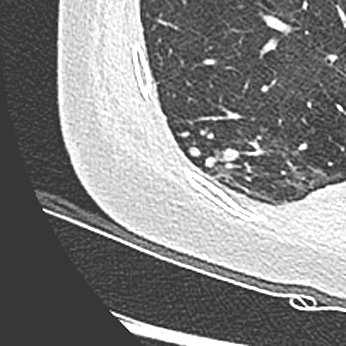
CT of the chest, targeted transverse slice, lung window settings.
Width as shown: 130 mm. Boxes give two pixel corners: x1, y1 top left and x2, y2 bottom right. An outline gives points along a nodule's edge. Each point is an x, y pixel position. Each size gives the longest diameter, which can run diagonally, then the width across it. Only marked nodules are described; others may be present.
On this image: Two nodules are seen on this slice. (1) 0.4 x 0.3 cm nodule, peripheral, within x1=182 y1=132 x2=191 y2=138. (2) 0.7 x 0.5 cm solid nodule, outline 223,156 223,160 237,158 239,153 235,149 228,149.
Impression: Two pulmonary nodules, the largest 0.7 cm on this slice.